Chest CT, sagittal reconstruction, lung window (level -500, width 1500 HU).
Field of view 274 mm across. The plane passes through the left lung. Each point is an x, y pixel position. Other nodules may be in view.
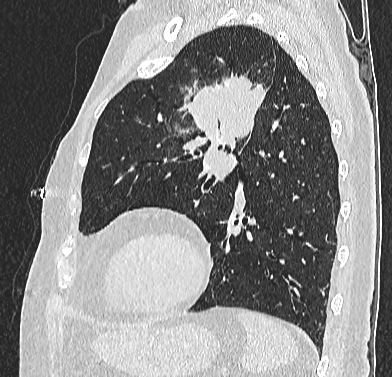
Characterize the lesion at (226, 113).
Solid mass in the left upper zone, about 58 by 43 mm.